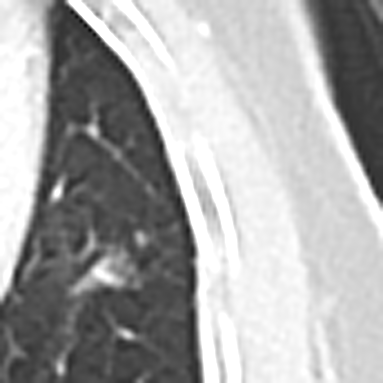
CT of the lungs, magnified transverse slice, lung window.
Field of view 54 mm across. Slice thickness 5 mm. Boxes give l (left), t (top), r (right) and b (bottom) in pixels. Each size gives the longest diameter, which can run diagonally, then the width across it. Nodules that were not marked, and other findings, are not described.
This slice shows a nodule of about 0.8 x 0.6 cm in the lung. It lies within l=85, t=249, r=137, b=291.